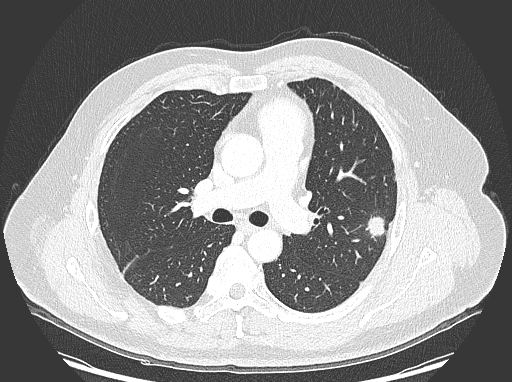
CT of the chest, contrast-enhanced, axial image, lung window (level -600, width 1500 HU).
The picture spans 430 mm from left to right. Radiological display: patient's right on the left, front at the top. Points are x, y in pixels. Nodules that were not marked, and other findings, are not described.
Solid nodule in the left mid zone, close to the pleura, about 1.8 x 1.6 cm. Position: (376, 226).